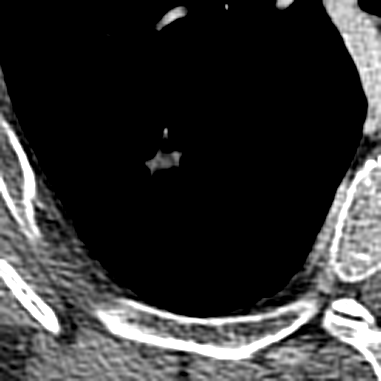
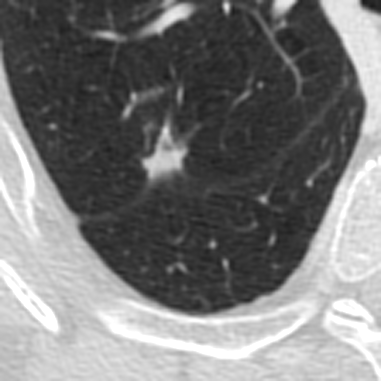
CT of the lungs, enlarged transverse slice, shown in a soft-tissue window and a lung window.
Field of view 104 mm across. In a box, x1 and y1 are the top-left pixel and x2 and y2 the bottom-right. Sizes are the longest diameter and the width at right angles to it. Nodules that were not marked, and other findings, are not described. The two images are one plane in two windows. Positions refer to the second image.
- Findings: Solid nodule in the lung, surrounded by aerated lung, about 16 x 12 mm.
- Position: x1=141 y1=128 x2=188 y2=181.
- Impression: 16 mm solid nodule in the lung.